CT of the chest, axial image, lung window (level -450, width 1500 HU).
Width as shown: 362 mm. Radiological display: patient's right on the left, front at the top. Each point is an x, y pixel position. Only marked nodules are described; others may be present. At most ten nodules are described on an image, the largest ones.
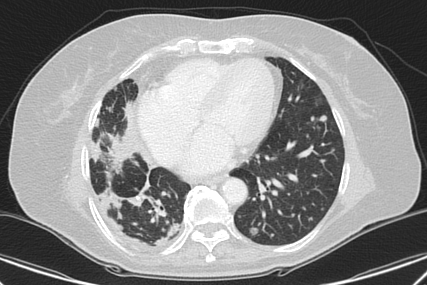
FINDINGS: There are 12 pulmonary nodules on this slice. (1) Pulmonary nodule, 0.4 x 0.3 cm, in the left lower zone, posteriorly, at (240, 217). (2) 0.9 x 0.8 cm pulmonary nodule in the left lower zone, posteriorly, subpleural, at (254, 231). (3) 0.4 x 0.4 cm pulmonary nodule in the left lower lung, posteriorly, subpleural, at (273, 235). (4) Pulmonary nodule, 0.4 x 0.3 cm, in the left lower zone, at (281, 115). (5) Pulmonary nodule, 0.5 x 0.4 cm, in the left lower lung, posteriorly, at (293, 215). (6) 0.4 x 0.3 cm pulmonary nodule in the lower zone of the left lung, posteriorly, surrounded by aerated lung, at (308, 193). (7) 0.5 x 0.4 cm pulmonary nodule in the left lower lung, posterior, subpleural, at (311, 218). (8) 0.6 x 0.5 cm pulmonary nodule in the left lower zone, at (313, 118). (9) Pulmonary nodule, 0.8 x 0.6 cm, in the left lower lung, at (324, 118). (10) 0.4 x 0.3 cm pulmonary nodule in the left lower zone, at (333, 149).
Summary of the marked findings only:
12 pulmonary nodules in the left lung, the largest 0.9 cm on this slice.